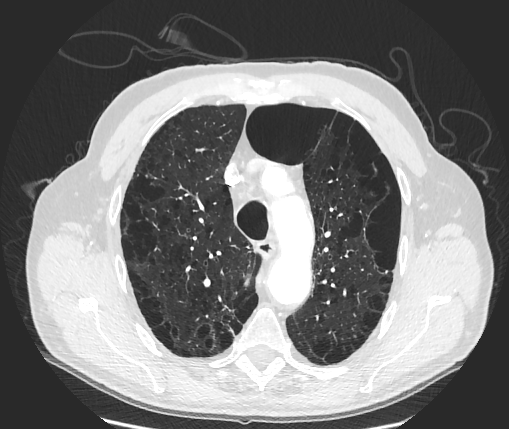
CT of the lungs, contrast-enhanced, transverse slice, lung window.
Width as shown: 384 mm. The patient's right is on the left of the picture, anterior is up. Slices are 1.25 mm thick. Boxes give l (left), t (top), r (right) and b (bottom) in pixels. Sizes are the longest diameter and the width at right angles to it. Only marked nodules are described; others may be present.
- Findings: Ovoid nodule in the lung, about 8 by 5 mm.
- Position: It lies within l=244, t=278, r=250, b=287.